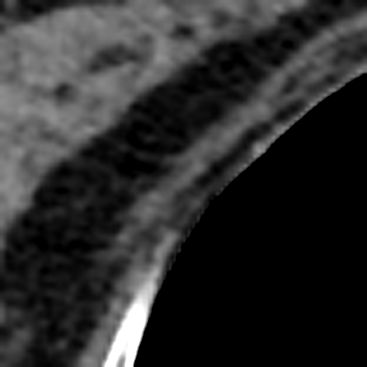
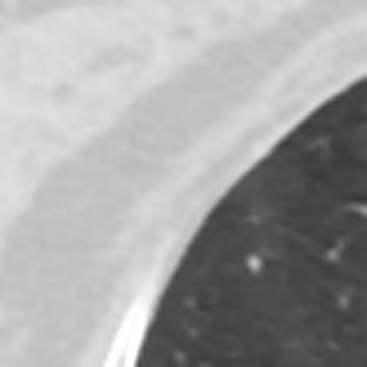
CT of the chest, magnified axial image, mediastinal window, then lung window.
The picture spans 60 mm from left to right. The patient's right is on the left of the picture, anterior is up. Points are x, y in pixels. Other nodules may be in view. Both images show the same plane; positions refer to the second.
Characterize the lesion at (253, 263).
Nodule in the lung, peripheral, about 0.4 x 0.3 cm. Distance to the pleura is about 9 mm.